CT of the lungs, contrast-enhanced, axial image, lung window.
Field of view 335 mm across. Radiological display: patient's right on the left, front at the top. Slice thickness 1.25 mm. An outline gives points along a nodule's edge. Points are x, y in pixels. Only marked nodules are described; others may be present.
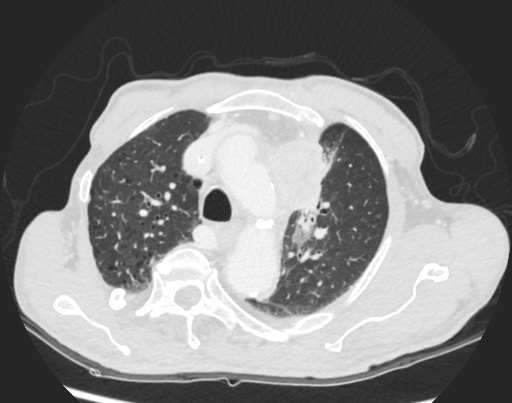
Findings: This slice shows a solid mass of about 46 by 36 mm in the left lung, anterior. It is dense throughout, with no ground-glass part. Its outline runs through 289,142 278,151 274,158 269,160 292,206 313,208 319,191 319,182 328,165 322,165 320,162 319,146 315,146 308,141.